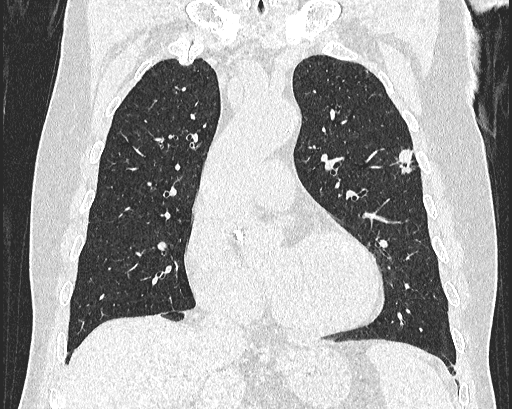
CT of the chest, coronal reconstruction, lung window (level -550, width 1400 HU).
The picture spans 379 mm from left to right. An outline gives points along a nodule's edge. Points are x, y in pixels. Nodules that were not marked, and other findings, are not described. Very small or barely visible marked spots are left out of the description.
Solid lung nodule in the left lung, about 13 by 10 mm. It is of uniform soft-tissue density and hides the vessels within it. Its edge follows (397, 159) (398, 161) (411, 161) (413, 152) (411, 150) (403, 150) (399, 154).